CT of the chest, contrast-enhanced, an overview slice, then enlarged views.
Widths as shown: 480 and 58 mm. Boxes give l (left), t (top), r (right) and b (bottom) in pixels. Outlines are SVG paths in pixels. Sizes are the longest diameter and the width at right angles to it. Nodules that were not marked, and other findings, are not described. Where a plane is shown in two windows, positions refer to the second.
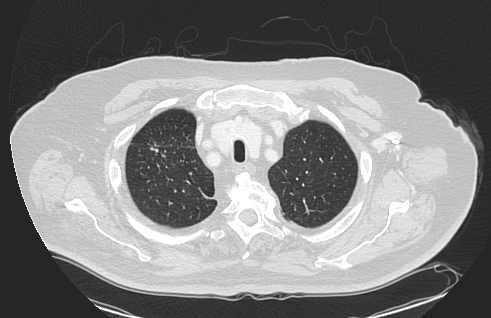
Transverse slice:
A lung nodule is seen in the right upper lung, away from the chest wall; it measures about 0.5 x 0.4 cm on this slice. Its bounding box is l=150, t=147, r=158, b=152.
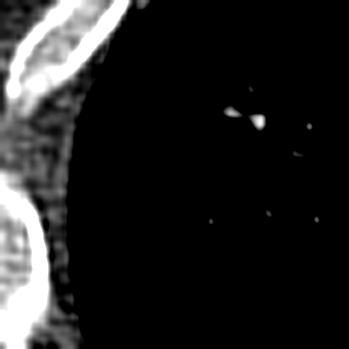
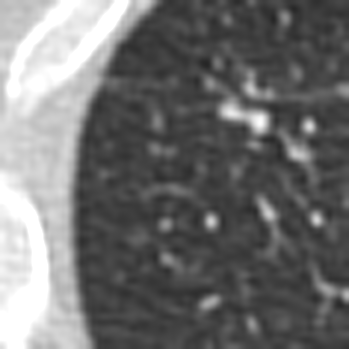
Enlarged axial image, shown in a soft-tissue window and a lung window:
There is a lung nodule in the upper zone of the right lung, surrounded by aerated lung, measuring about 0.5 x 0.4 cm in its largest part. On this slice it appears as two separate parts. Its edge follows M219 110L228 123L247 118L238 101H228Z.
Conclusion: Lung nodule in the right upper lung, up to 0.5 cm on these images.